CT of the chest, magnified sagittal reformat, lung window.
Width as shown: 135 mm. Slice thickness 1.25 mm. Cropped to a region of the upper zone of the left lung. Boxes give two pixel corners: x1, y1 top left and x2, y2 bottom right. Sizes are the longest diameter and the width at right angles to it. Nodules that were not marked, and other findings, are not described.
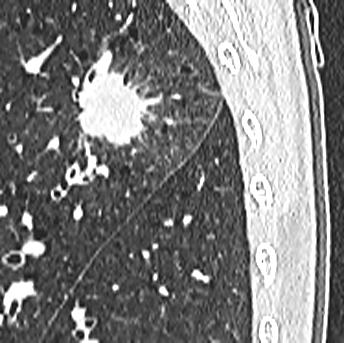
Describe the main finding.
Solid lung mass in the left upper lung, about 3.0 x 2.9 cm.
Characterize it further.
It is of uniform soft-tissue density and hides the vessels within it.
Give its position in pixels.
Position: x1=77 y1=76 x2=151 y2=148.